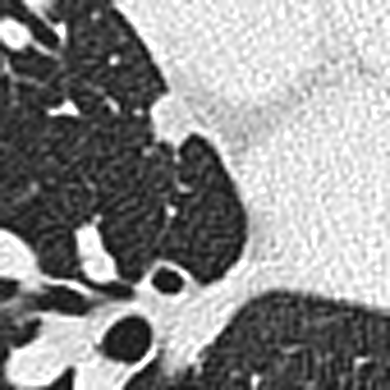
CT of the lungs, enlarged transverse slice, lung window settings.
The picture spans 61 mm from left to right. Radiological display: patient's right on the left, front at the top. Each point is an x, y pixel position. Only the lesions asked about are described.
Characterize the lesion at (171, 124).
Solid nodule, about 0.9 x 0.7 cm.